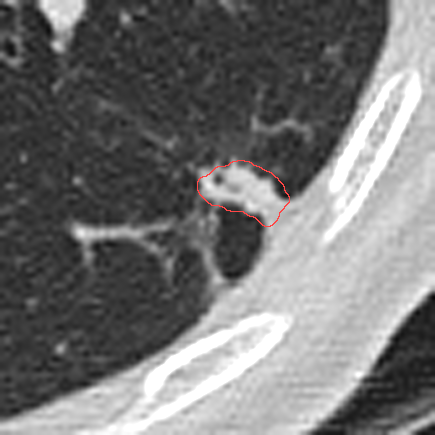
Chest CT, magnified axial image, lung window (level -450, width 1500 HU).
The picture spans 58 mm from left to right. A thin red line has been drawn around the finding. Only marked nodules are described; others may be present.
- Findings: There is a solid nodule in the lung, in contact with the chest wall pleura, measuring about 1.2 x 0.8 cm.
- Appearance: It is dense throughout, with no ground-glass part.